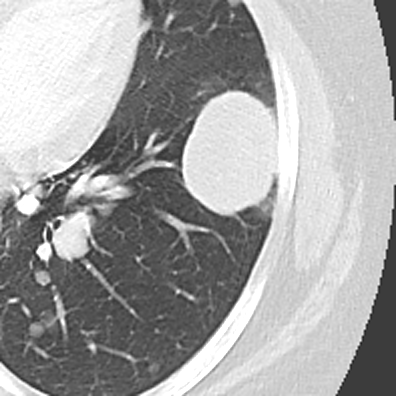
CT of the lungs, axial image, magnified, lung window.
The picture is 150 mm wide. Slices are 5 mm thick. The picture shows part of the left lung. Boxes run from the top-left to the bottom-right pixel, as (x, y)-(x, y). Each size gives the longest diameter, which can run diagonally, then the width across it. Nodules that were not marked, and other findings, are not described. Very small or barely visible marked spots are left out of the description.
This slice shows at least four lesions. (1) Lung nodule, 7 by 5 mm, in the left lung, within (28, 324)-(43, 339). (2) Lung nodule, 7 mm, in the left lung, away from the chest wall, within (34, 271)-(51, 288). (3) Lung nodule, 17 by 16 mm, in the left lung, within (53, 217)-(93, 260). (4) Solid mass, 48 by 36 mm, in the left lung, in contact with the chest wall pleura, within (181, 90)-(278, 214).